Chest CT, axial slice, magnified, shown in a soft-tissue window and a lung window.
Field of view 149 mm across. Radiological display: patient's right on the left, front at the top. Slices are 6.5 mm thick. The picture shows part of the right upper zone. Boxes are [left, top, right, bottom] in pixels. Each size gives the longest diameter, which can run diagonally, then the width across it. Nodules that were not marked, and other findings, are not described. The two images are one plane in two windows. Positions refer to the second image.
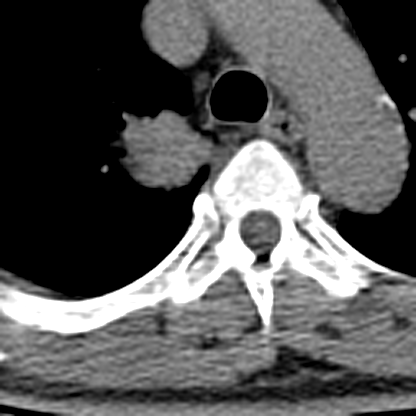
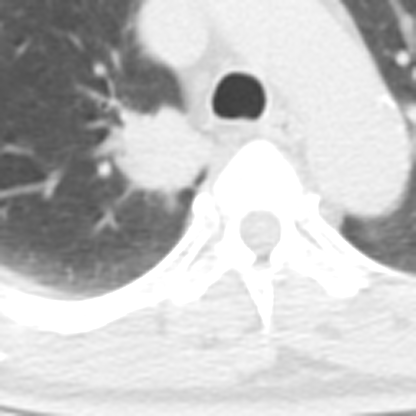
Findings: This slice shows a solid mass of about 44 x 39 mm in the right upper zone, abutting the mediastinal or hilar structures. Its bounding box is [95, 105, 218, 211].
Summary: 44 mm solid mass in the right upper zone. A lung mass over 3 cm is treated as cancer until proven otherwise and usually needs PET/CT and tissue sampling.